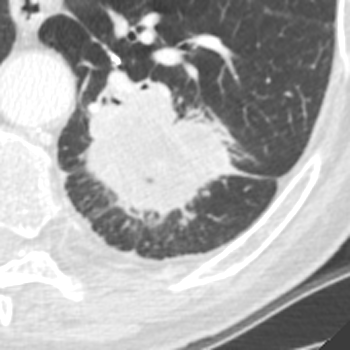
Thoracic CT, axial slice, magnified, lung window.
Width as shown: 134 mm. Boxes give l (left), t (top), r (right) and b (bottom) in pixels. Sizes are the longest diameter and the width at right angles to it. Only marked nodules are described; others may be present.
- Findings: There is a mass in the lung, measuring about 5.7 x 4.8 cm.
- Position: It lies within l=86, t=84, r=230, b=219.